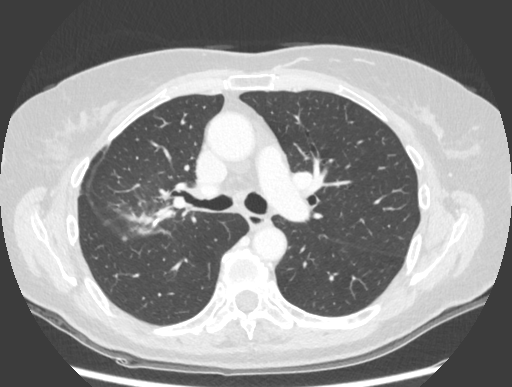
Chest CT, an overview slice, then enlarged views.
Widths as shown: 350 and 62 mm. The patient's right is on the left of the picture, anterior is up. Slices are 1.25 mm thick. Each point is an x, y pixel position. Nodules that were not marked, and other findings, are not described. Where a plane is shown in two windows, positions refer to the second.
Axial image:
There are three pulmonary nodules on this slice. (1) 4 mm nodule in the right mid lung, away from the chest wall, at (125, 237). (2) 10 x 8 mm solid nodule in the right mid zone, at (144, 220). (3) Solid nodule, 13 x 8 mm, in the mid zone of the right lung, at (165, 213).
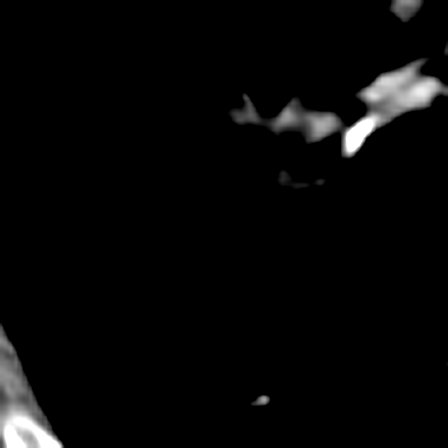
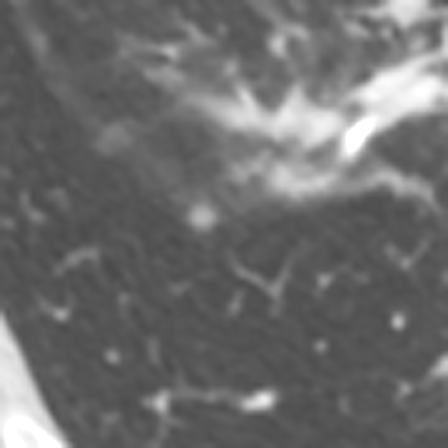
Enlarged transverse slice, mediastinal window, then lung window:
There are two pulmonary nodules on this slice. (1) Nodule, 4 mm, away from the chest wall, at (203, 218). (2) Solid nodule, 10 x 8 mm, at (300, 129).
Impression: Multiple pulmonary nodules in the right lung.